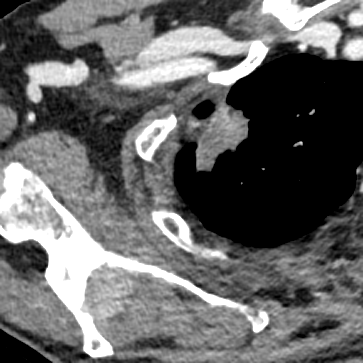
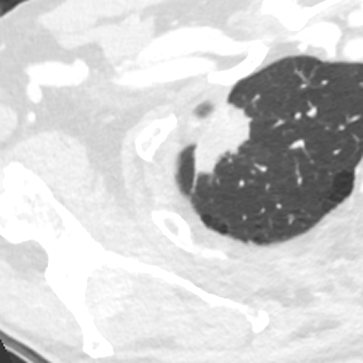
Chest CT, enlarged transverse slice, mediastinal window, then lung window.
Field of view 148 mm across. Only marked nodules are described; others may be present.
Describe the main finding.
This slice shows a solid mass of about 31 by 26 mm in the lung, against the costal pleura.
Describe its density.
It is dense throughout, with no ground-glass part. On the soft-tissue window it remains visible, about 50 HU.